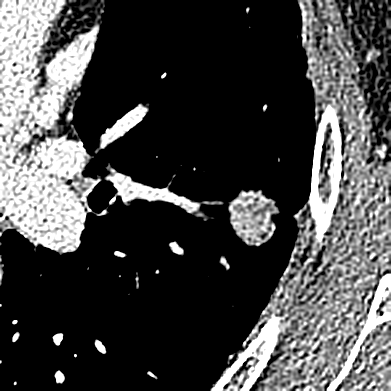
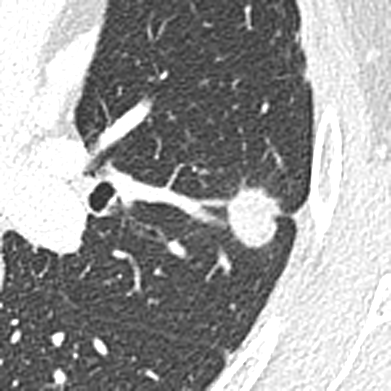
Thoracic CT, enlarged transverse slice, mediastinal window, then lung window.
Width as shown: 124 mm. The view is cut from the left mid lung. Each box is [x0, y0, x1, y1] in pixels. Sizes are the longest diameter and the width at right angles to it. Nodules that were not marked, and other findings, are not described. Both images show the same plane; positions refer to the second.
Solid lung nodule in the left mid zone, peripheral, about 20 by 17 mm. It is dense throughout, with no ground-glass part. It is of soft-tissue attenuation, about 70 HU. Its bounding box is [227, 188, 282, 250].